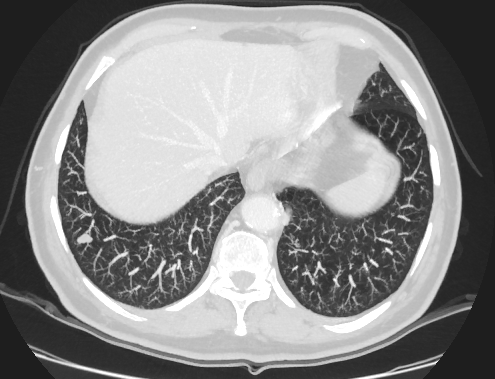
Chest CT, contrast-enhanced, 10 mm axial MIP, lung window.
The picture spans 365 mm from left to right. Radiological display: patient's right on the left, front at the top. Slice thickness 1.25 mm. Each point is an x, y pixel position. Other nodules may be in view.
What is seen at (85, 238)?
Solid nodule in the right lower lobe, posteriorly, about 11 by 6 mm.